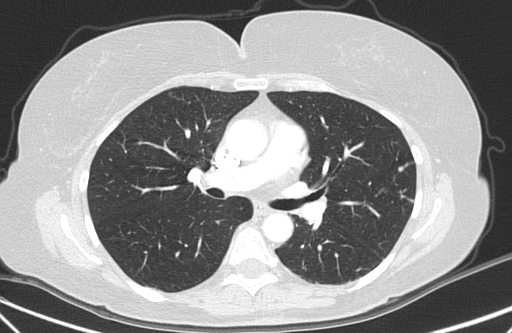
Thoracic CT, contrast-enhanced, transverse slice, lung window.
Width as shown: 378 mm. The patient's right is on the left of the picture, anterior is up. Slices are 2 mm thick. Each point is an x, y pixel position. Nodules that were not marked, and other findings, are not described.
This slice shows a nodule of about 0.5 x 0.4 cm in the left mid lung, subpleural. Distance to the pleura is about 8 mm. It lies at (401, 169).